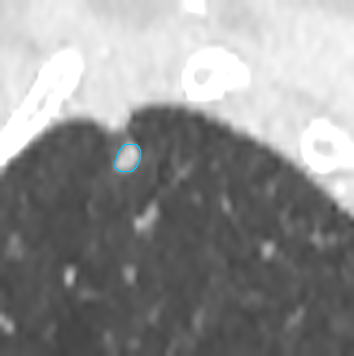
CT of the chest, enlarged sagittal reconstruction, lung window.
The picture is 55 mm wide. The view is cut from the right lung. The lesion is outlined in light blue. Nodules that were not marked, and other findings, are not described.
This plane shows a nodule of about 0.4 x 0.3 cm in the right lung.